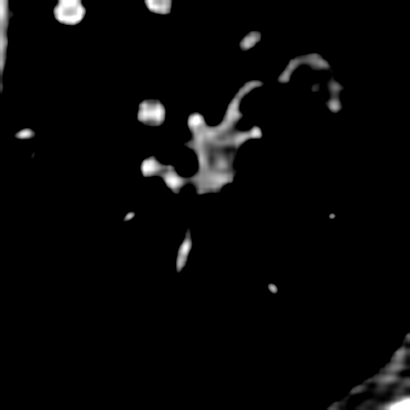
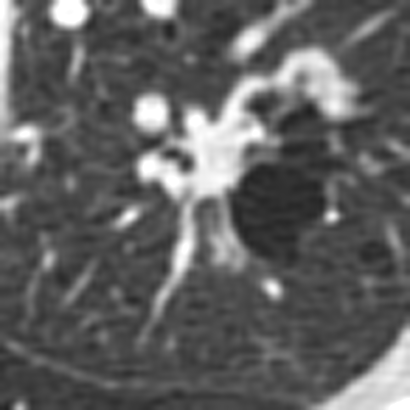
CT of the lungs, magnified axial slice, mediastinal window, then lung window.
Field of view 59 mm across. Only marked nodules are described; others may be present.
Solid nodule in the lung, surrounded by aerated lung, about 1.3 x 0.9 cm.